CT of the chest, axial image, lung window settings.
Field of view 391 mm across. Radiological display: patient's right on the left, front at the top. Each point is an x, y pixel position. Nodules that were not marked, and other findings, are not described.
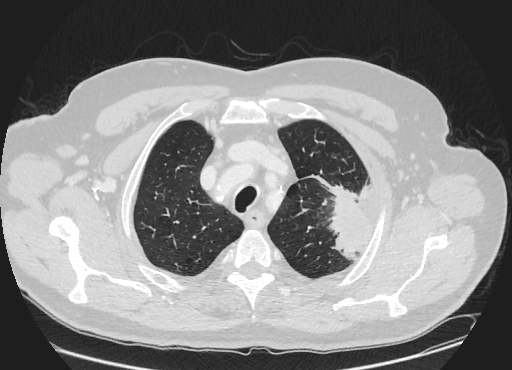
FINDINGS: Solid mass in the upper zone of the left lung, abutting the pleura, about 65 by 42 mm. It lies at (354, 218).
Summary: Left upper zone: solid mass, 65 mm.